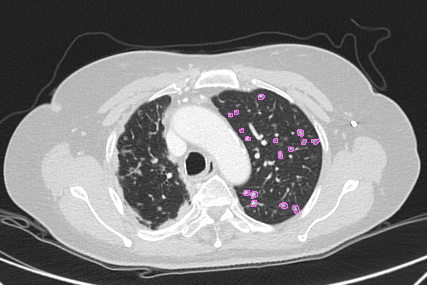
Thoracic CT with intravenous contrast, axial image, lung window settings.
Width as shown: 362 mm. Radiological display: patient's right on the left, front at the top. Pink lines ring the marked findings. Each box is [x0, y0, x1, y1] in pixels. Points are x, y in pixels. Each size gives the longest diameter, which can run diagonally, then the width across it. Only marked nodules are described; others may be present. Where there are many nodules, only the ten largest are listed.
This slice shows many nodules. (1) 0.4 x 0.4 cm solid nodule in the left upper zone, posterior, at (246, 192). (2) 0.5 x 0.4 cm solid nodule in the upper zone of the left lung, posterior, at (253, 194). (3) Solid nodule, 0.5 x 0.4 cm, in the left upper zone, posteriorly, at (254, 202). (4) 0.4 x 0.3 cm nodule in the left upper zone, anteriorly, subpleural, at (261, 96). (5) 0.5 x 0.2 cm nodule in the upper zone of the left lung, surrounded by aerated lung, at (280, 156). (6) 0.5 x 0.4 cm nodule in the upper zone of the left lung, posterior, within [280, 203, 286, 207]. (7) Nodule, 0.6 x 0.4 cm, in the upper zone of the left lung, posterior, against the costal pleura, at (295, 208). (8) 0.5 x 0.4 cm nodule in the upper zone of the left lung, at (300, 132). (9) Nodule, 0.4 x 0.2 cm, in the upper zone of the left lung, at (304, 141). (10) Nodule, 0.5 x 0.3 cm, in the left upper lung, within [312, 140, 318, 143].